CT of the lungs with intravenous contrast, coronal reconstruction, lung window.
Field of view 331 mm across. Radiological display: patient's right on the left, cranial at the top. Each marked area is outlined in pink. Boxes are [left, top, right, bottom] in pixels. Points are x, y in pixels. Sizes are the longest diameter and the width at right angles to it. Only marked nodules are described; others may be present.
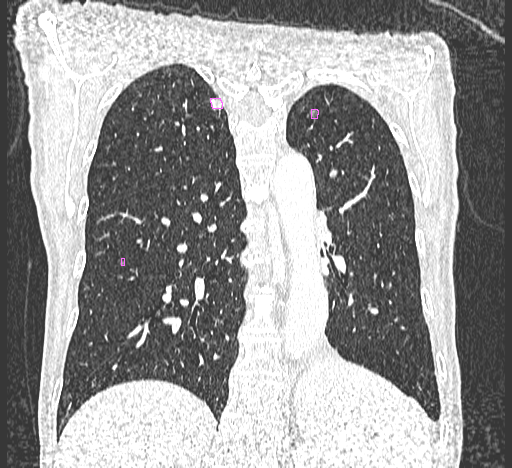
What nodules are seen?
Three nodules are seen on this plane. (1) 0.4 x 0.2 cm pulmonary nodule in the right mid lung, at (122, 259). (2) 0.9 x 0.7 cm solid pulmonary nodule in the right upper lung, within [211, 99, 221, 107]. (3) Pulmonary nodule, 0.5 x 0.4 cm, in the left upper zone, at (314, 112).